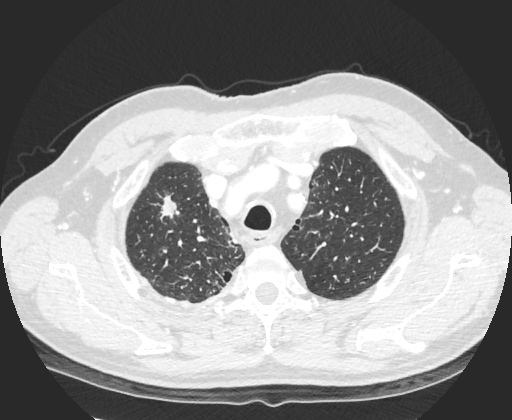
Thoracic CT, transverse slice, lung window.
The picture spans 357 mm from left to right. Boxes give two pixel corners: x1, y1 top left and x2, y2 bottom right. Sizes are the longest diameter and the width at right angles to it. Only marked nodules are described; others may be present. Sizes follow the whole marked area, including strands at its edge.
Findings: There is an irregular solid nodule in the right upper lobe, anterior, measuring about 1.5 x 1.0 cm. It is dense throughout, with no ground-glass part. Its bounding box is x1=162 y1=196 x2=175 y2=216.